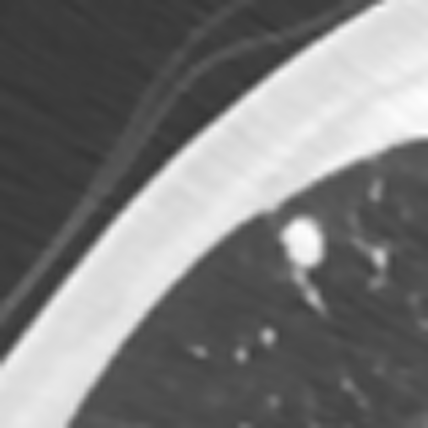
CT of the chest, enlarged transverse slice, lung window.
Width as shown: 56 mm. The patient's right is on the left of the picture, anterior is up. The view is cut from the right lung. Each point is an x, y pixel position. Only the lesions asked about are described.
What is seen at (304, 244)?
Solid lung nodule in the right lung, subpleural, about 0.6 x 0.5 cm. It is of uniform soft-tissue density and hides the vessels within it.